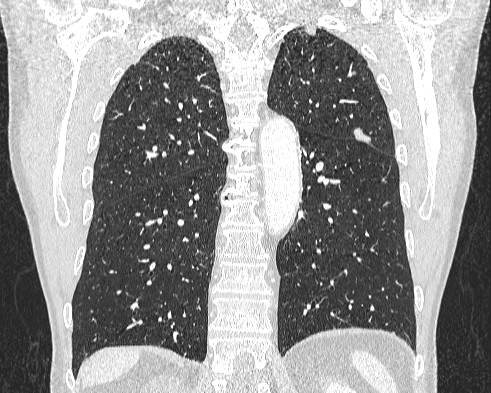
Thoracic CT, coronal reformat, lung window (level -500, width 1500 HU).
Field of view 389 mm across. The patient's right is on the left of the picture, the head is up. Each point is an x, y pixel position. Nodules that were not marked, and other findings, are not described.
- Findings: This plane shows two pulmonary nodules. (1) Solid lesion, 9 mm, in the left upper lobe, at (311, 30). (2) Solid nodule, 16 by 9 mm, in the left lung, at (359, 135).
- Impression: Two pulmonary nodules in the left lung, the largest 16 mm on this plane.